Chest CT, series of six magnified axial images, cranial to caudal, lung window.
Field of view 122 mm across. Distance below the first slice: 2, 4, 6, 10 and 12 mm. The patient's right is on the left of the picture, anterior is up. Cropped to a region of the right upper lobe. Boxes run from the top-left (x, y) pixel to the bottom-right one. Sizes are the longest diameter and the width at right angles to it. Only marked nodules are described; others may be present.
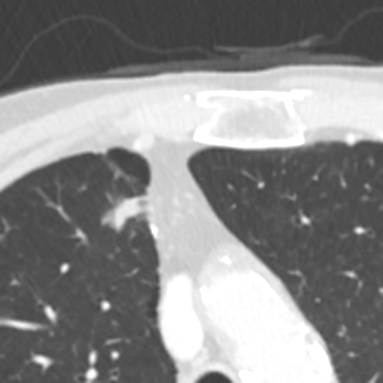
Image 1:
This slice shows a solid pulmonary nodule of about 14 x 9 mm in the right upper lobe. Position: (105, 196) to (144, 234).
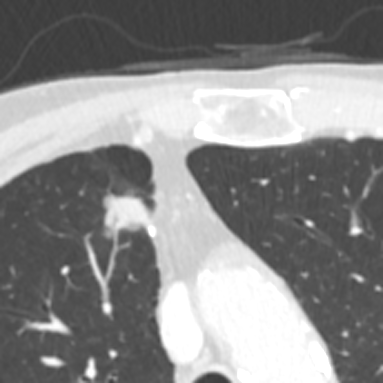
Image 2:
A solid pulmonary nodule is seen in the right upper lobe, against the mediastinum or hilum; it measures about 18 x 17 mm on this slice. It is of uniform soft-tissue density and hides the vessels within it. Position: (100, 194) to (150, 237).
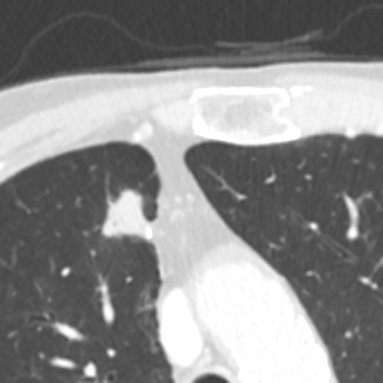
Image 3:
Solid pulmonary nodule in the right upper lobe, against the mediastinum or hilum, about 18 x 17 mm. Its bounding box is (102, 189) to (150, 242).
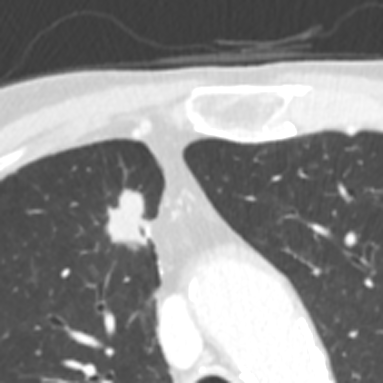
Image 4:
Solid pulmonary nodule in the right upper lobe, against the mediastinum or hilum, about 20 x 13 mm. It lies within (107, 189) to (147, 251).
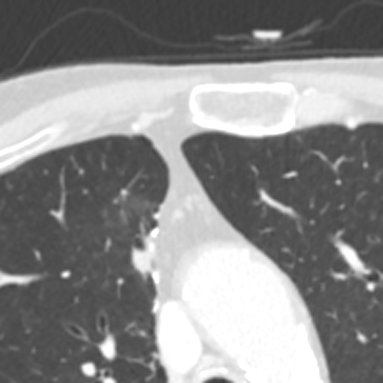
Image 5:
A solid pulmonary nodule is seen in the right upper lobe; it measures about 9 x 6 mm on this slice. Its bounding box is (134, 250) to (153, 274).
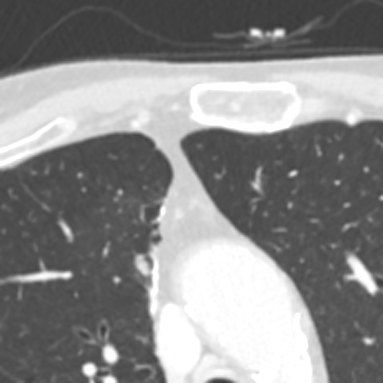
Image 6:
This slice shows a solid pulmonary nodule of about 7 x 4 mm in the right upper lobe. Location on the image: (136, 255) to (150, 276).
Summary: Solid pulmonary nodule in the right upper lobe, up to 20 mm on these images.